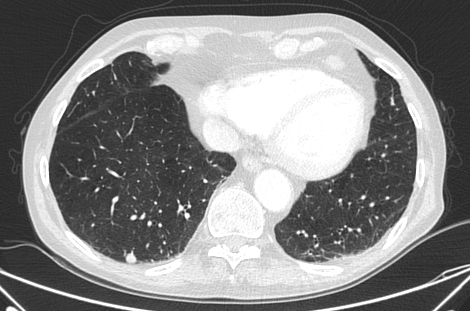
CT of the lungs with intravenous contrast, six axial slices from top to bottom, lung window.
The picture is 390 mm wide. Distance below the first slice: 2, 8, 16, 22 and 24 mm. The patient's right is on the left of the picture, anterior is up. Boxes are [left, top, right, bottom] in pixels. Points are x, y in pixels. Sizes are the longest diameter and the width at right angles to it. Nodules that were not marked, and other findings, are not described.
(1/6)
There is a solid nodule in the right lower zone, posteriorly, in contact with the chest wall pleura, measuring about 1.0 x 0.9 cm. It lies within [125, 253, 136, 263].
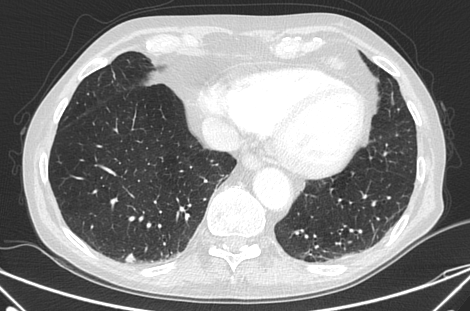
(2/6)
There is a solid nodule in the right lower zone, posteriorly, measuring about 0.8 x 0.7 cm. It lies within [125, 253, 135, 262].
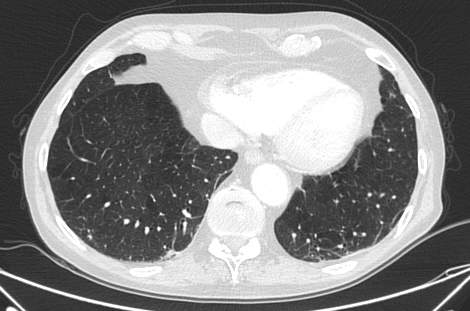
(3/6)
Solid nodule in the lower zone of the right lung, posteriorly, about 1.4 x 0.6 cm. Its bounding box is [162, 249, 175, 259].
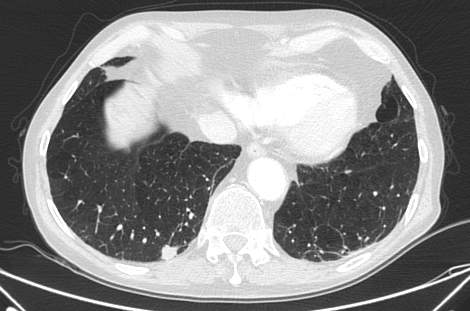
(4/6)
This slice shows a solid nodule of about 1.9 x 1.3 cm in the right lower zone, posteriorly. Its bounding box is [161, 245, 179, 260].
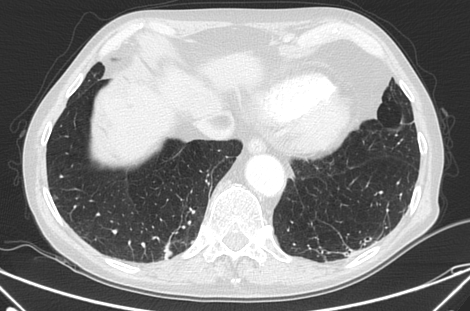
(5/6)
A solid nodule is seen in the right lower lung, posterior; it measures about 0.6 x 0.5 cm on this slice. It lies at (169, 253).
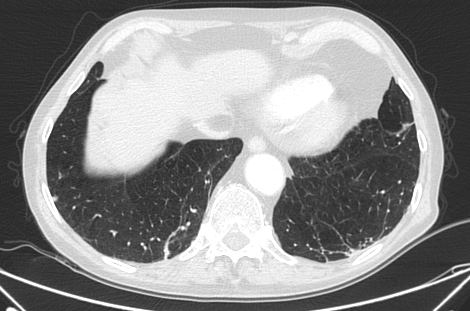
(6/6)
This slice shows at least three nodules. (1) 0.5 x 0.5 cm nodule in the right basal lung, in contact with the chest wall pleura, at (55, 198). (2) 0.5 x 0.4 cm nodule in the basal zone of the right lung, posteriorly, at (183, 228). (3) Cluster of touching nodules or irregular nodule, 1.4 x 0.7 cm, in the left basal zone, posterior, within [347, 248, 362, 257].
Summary: These slices show multiple nodules in both lungs.